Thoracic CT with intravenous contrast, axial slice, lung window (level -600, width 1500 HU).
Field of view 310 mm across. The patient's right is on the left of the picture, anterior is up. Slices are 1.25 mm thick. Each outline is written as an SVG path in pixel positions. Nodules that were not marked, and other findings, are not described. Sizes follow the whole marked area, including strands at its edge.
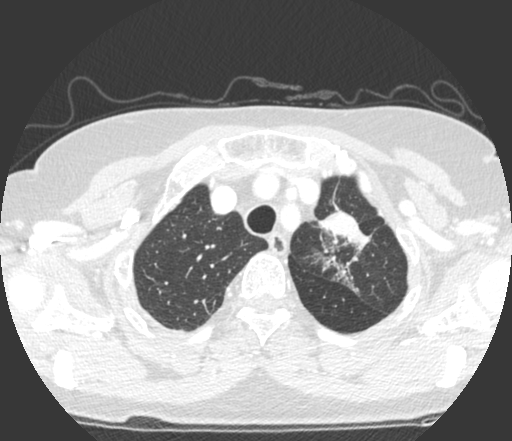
A solid mass is seen in the upper zone of the left lung; it measures about 32 x 17 mm on this slice. Its outline runs through M319 221L326 229L329 228L334 236L337 233L346 235L349 241H359L360 249L368 240V237L362 235L358 230L354 220L340 211L323 221Z.